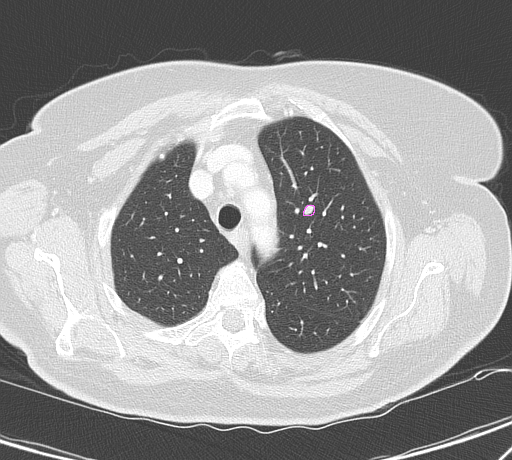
CT of the lungs, axial slice through the upper lungs, lung window (level -600, width 1600 HU).
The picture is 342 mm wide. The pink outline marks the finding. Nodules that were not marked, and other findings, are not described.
{"findings": "This slice shows an oval nodule of about 8 x 6 mm in the upper zone of the left lung, away from the chest wall."}